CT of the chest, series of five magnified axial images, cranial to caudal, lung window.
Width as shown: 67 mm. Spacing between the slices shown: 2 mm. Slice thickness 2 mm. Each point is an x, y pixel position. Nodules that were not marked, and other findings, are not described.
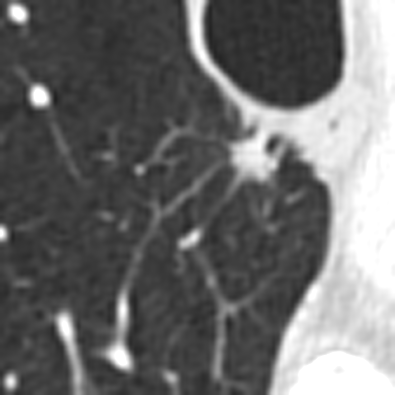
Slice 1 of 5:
Solid lung nodule, about 0.9 x 0.9 cm. Location on the image: (251, 158).
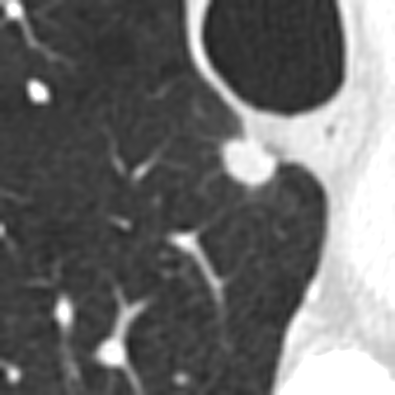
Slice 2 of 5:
A solid lung nodule is seen; it measures about 1.0 x 0.8 cm on this slice. It is dense throughout, with no ground-glass part. Position: (248, 161).
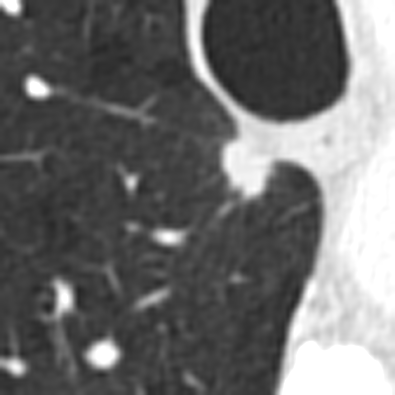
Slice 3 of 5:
A round solid lung nodule is seen; it measures about 1.1 x 1.0 cm on this slice.
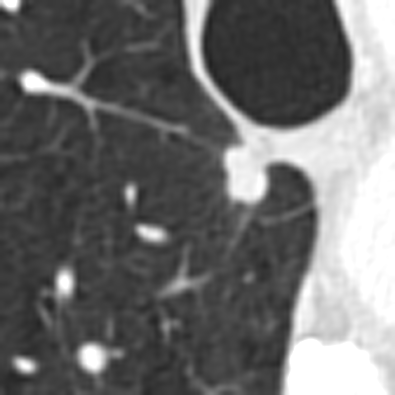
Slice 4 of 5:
This slice shows a solid lung nodule of about 1.0 x 0.8 cm.
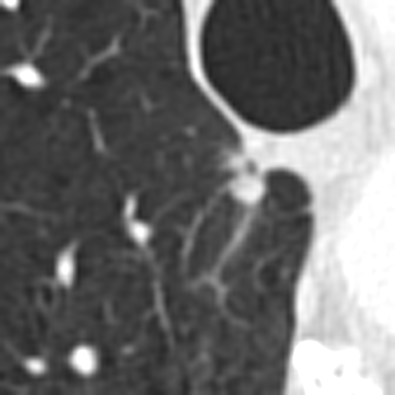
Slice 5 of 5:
There is a solid lung nodule, measuring about 0.5 x 0.5 cm. This slice passes near its lower edge. Location on the image: (249, 190).
Impression: Solid lung nodule. It measures 1.1 x 1.0 cm on its widest slice and 9 mm from top to bottom, volume about 480 mm³.